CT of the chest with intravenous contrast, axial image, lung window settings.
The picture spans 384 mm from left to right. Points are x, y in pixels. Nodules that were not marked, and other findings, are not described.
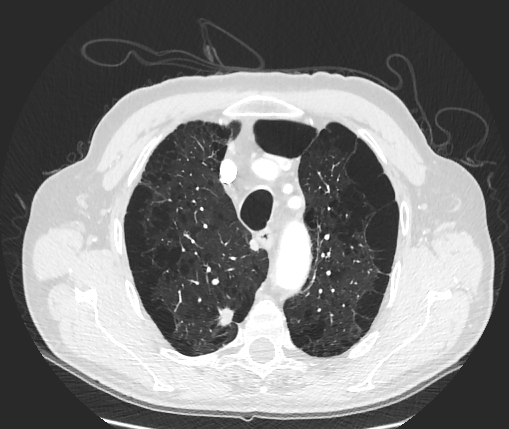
{"findings": "Two nodules are seen on this slice. (1) 14 by 12 mm solid nodule in the upper zone of the right lung, posteriorly, at (226, 314). (2) Solid nodule, 10 by 6 mm, at (253, 242).", "impression": "Two pulmonary nodules, the largest 14 mm on this slice."}